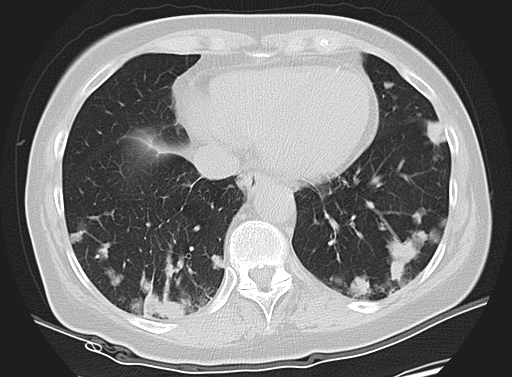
Thoracic CT, axial slice, lung window.
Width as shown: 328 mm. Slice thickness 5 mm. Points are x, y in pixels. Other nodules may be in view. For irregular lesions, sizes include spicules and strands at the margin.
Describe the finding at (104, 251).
Cluster of touching nodules or irregular nodule in the basal zone of the right lung, posteriorly, subpleural, about 1.2 x 0.9 cm.
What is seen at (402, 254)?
Irregular mass or group of merging nodules in the left lower zone, posterior, about 5.2 x 2.5 cm.
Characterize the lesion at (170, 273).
Nodule in the right basal zone, posterior, about 0.9 x 0.5 cm.